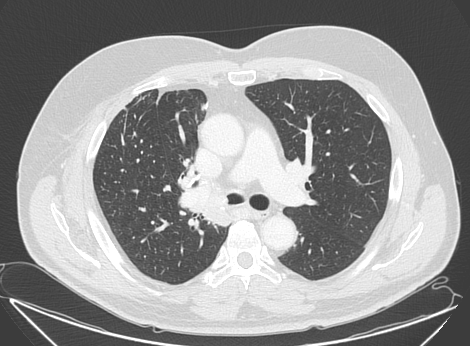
CT of the lungs with intravenous contrast, an overview slice, then enlarged views.
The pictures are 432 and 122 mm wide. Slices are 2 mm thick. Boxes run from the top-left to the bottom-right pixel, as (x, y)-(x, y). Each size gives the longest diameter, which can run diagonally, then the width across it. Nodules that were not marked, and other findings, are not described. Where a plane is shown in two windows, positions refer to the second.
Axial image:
This slice shows an ovoid solid mass of about 34 x 23 mm in the mid zone of the right lung, abutting the mediastinal or hilar structures. Position: (204, 192)-(231, 226).
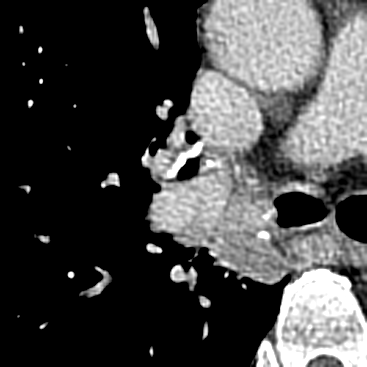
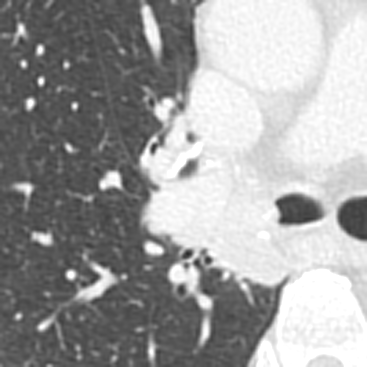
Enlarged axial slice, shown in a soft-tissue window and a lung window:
At this level it is about 34 x 23 mm. On the soft-tissue window it remains visible, about 70 HU. Its bounding box is (212, 191)-(289, 286).
Conclusion: Solid mass in the mid zone of the right lung, up to 34 mm on these images.